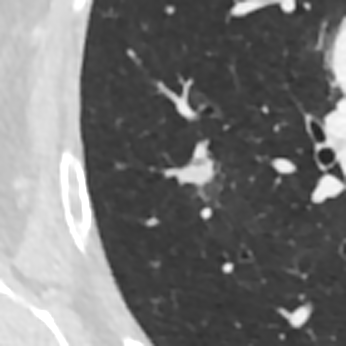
CT of the lungs, enlarged axial slice, lung window (level -500, width 1500 HU).
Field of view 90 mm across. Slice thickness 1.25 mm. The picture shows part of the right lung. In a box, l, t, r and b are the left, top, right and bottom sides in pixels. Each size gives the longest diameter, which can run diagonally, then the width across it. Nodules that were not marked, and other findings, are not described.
{"findings": "This slice shows a solid pulmonary nodule of about 13 by 9 mm in the right lung.", "position": "l=176, t=141, r=215, b=185."}